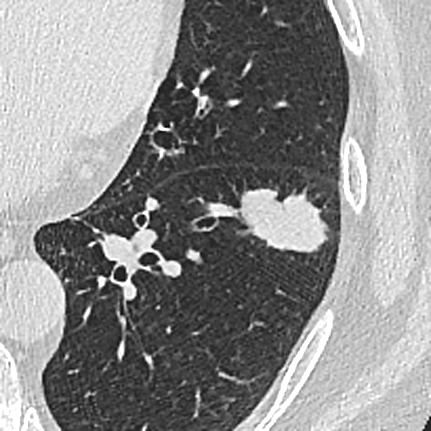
CT of the lungs, transverse slice, magnified, lung window (level -500, width 1500 HU).
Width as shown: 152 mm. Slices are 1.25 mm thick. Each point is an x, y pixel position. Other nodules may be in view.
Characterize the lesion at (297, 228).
Solid mass, about 3.4 x 2.2 cm.